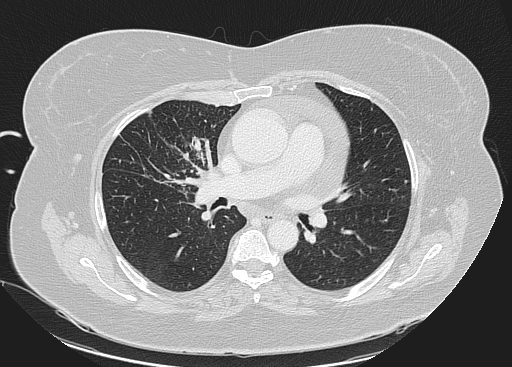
Thoracic CT, transverse slice, lung window.
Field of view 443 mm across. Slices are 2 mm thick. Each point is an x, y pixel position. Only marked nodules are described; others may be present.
{"findings": "This slice shows a pulmonary nodule of about 0.6 x 0.5 cm in the left mid zone, in contact with the chest wall pleura.", "position": "(407, 181).", "impression": "Pulmonary nodule in the left mid zone, 0.6 cm."}